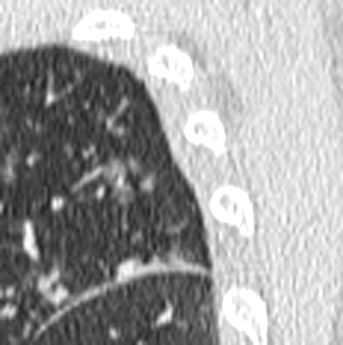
CT of the lungs, enlarged sagittal reconstruction, lung window settings.
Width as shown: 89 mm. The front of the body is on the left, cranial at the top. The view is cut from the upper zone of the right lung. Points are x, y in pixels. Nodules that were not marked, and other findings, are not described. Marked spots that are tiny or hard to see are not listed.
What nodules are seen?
At least three nodules are seen on this plane. (1) Lung nodule, 6 mm, in the right upper zone, at (115, 169). (2) Lung nodule, 6 x 4 mm, in the right upper lung, at (124, 194). (3) Lung nodule, 5 x 3 mm, in the right upper lung, at (151, 179).